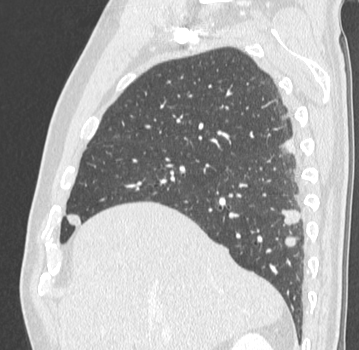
CT of the lungs with intravenous contrast, sagittal reconstruction, lung window.
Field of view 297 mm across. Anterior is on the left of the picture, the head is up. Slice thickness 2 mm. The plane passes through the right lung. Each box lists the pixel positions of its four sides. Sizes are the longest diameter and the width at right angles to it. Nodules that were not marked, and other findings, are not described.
Findings: There are four pulmonary nodules on this plane. (1) Solid lung nodule, 14 x 10 mm, in the lower zone of the right lung, anterior, within left=67, top=213, right=81, bottom=224. (2) 13 x 10 mm solid lung nodule in the right mid lung, posteriorly, within left=283, top=139, right=294, bottom=154. (3) Solid lung nodule, 17 x 14 mm, in the right lower lung, posteriorly, within left=281, top=211, right=300, bottom=223. (4) 13 x 11 mm solid lung nodule in the right lower lung, posteriorly, within left=285, top=235, right=299, bottom=247.
Conclusion: Four pulmonary nodules, the largest 17 mm on this plane.